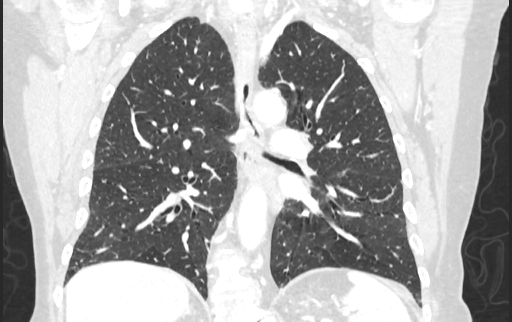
Thoracic CT, contrast-enhanced, coronal reformat, lung window.
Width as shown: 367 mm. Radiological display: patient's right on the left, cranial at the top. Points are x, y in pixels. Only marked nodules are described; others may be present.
A nodule is seen in the lower zone of the left lung; it measures about 4 mm on this plane. Location on the image: (396, 216).